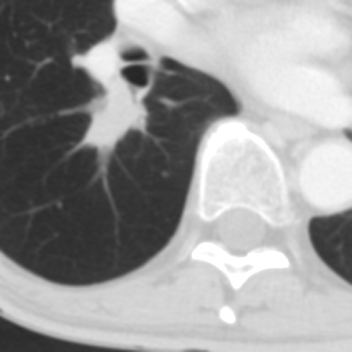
CT of the chest, magnified axial image, lung window.
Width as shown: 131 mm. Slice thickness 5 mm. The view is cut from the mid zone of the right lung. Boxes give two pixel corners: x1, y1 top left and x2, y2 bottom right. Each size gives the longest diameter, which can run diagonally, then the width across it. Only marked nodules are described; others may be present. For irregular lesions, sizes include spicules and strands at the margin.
Findings: At least two lesions are seen on this slice. (1) Pulmonary nodule, 0.6 x 0.5 cm, in the right lung, against the mediastinum or hilum, within x1=73 y1=54 x2=85 y2=68. (2) 3.2 x 2.4 cm irregular mass or group of merging nodules in the right mid lung, within x1=78 y1=82 x2=146 y2=164.
IMPRESSION: Multiple pulmonary lesions, up to 3.2 cm here.